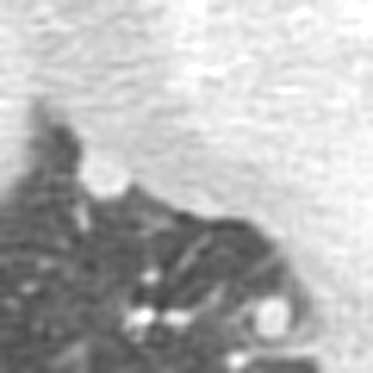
Chest CT, enlarged transverse slice, lung window.
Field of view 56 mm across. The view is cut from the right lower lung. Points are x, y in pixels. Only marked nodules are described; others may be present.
- Findings: Two nodules are seen on this slice. (1) 10 by 6 mm solid lung nodule in the lower zone of the right lung, at (100, 174). (2) Lung nodule, 6 mm, in the right lung, at (273, 320).
- Impression: Multiple pulmonary nodules, up to 10 mm here.